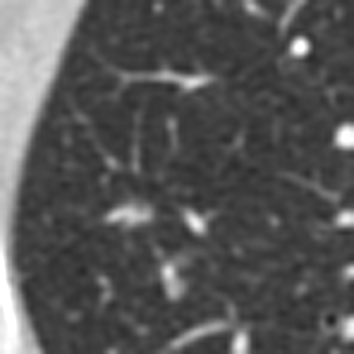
Thoracic CT, series of five magnified axial images, cranial to caudal, lung window.
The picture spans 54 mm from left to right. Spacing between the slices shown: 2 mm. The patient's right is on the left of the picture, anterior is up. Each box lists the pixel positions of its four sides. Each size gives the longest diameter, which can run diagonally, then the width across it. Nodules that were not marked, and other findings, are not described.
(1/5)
Subsolid nodule in the lung, surrounded by aerated lung, about 0.5 x 0.3 cm. Location on the image: left=126, top=207, right=157, bottom=229.
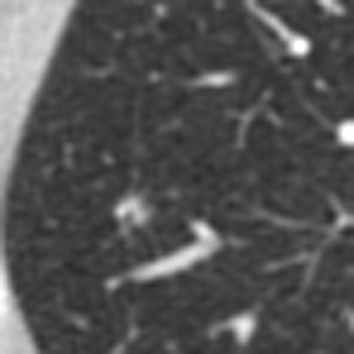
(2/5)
A subsolid nodule is seen in the lung, away from the chest wall; it measures about 0.4 x 0.4 cm on this slice. Location on the image: left=129, top=196, right=152, bottom=224.
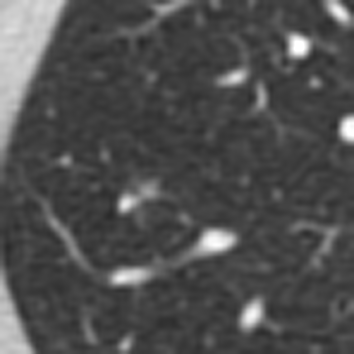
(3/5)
There is a subsolid nodule in the lung, measuring about 0.3 x 0.3 cm. Its bounding box is left=144, top=182, right=162, bottom=200.
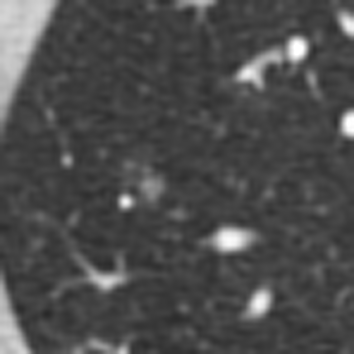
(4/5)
There is a subsolid nodule in the lung, measuring about 0.4 x 0.3 cm. Location on the image: left=144, top=182, right=166, bottom=203.
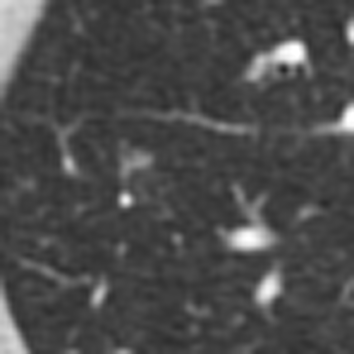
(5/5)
This slice shows a subsolid nodule of about 0.4 x 0.3 cm in the lung. Its bounding box is left=124, top=153, right=150, bottom=174.
IMPRESSION: Subsolid nodule in the lung, up to 0.5 cm on these images.